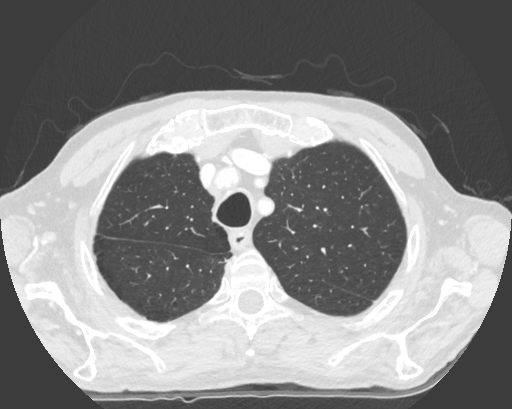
CT of the chest, contrast-enhanced, series of six axial images, cranial to caudal, lung window (level -600, width 1600 HU).
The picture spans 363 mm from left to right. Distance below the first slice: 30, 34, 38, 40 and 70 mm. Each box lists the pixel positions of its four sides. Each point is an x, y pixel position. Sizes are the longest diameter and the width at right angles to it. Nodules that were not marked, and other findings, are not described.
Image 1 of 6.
No nodule is recorded at this level.
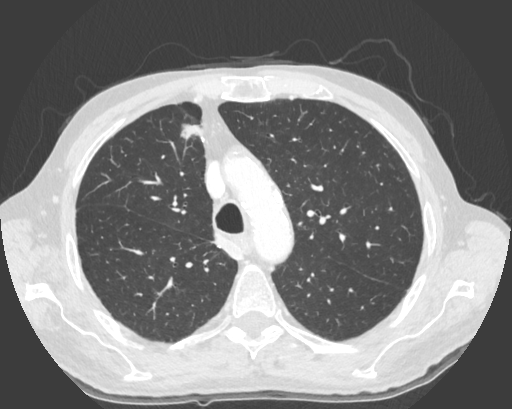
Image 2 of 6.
This slice shows a solid nodule of about 17 x 13 mm in the right upper lobe, anterior. Position: left=180, top=124, right=203, bottom=140.
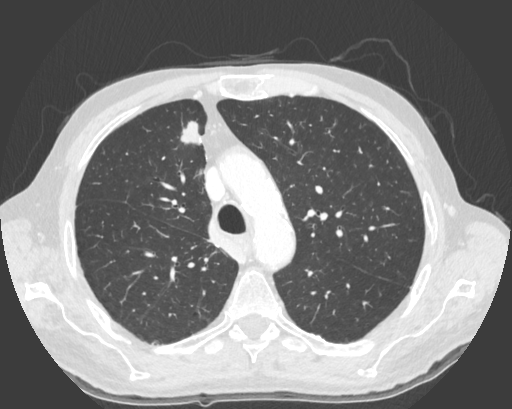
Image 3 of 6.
This slice shows a solid nodule of about 19 x 16 mm in the right upper lobe, anterior, abutting the mediastinal or hilar structures. It is dense throughout, with no ground-glass part. Its bounding box is left=180, top=120, right=202, bottom=145.
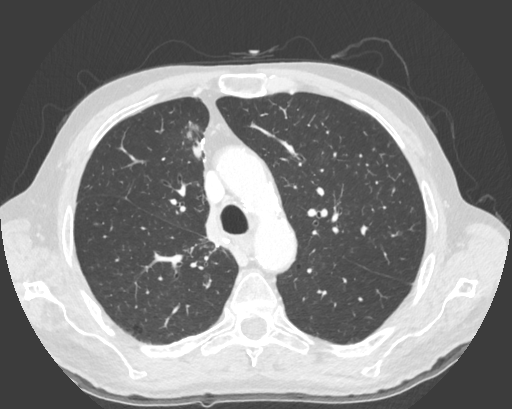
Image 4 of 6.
There are two pulmonary nodules on this slice. (1) 13 x 8 mm solid nodule in the right upper lobe, anteriorly, within left=187, top=121, right=198, bottom=139. (2) Solid nodule, 10 x 5 mm, in the right upper lobe, anteriorly, within left=194, top=143, right=200, bottom=157.
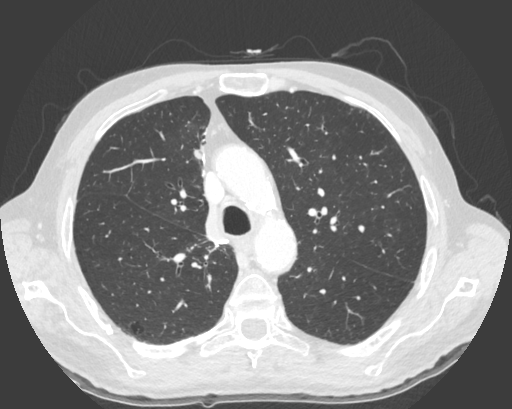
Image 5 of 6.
Solid nodule in the right upper lobe, anteriorly, about 7 x 4 mm. Location on the image: (198, 155).
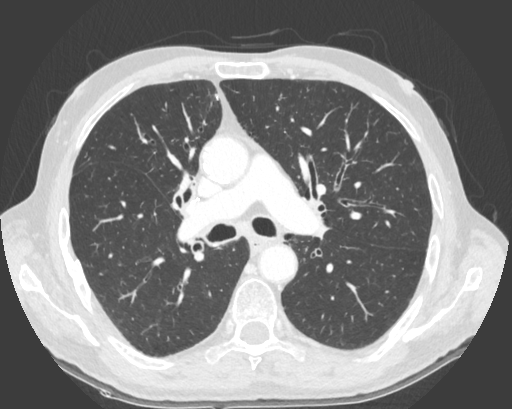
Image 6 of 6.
No nodule is marked on this slice.
IMPRESSION: These slices show multiple nodules in the right lung.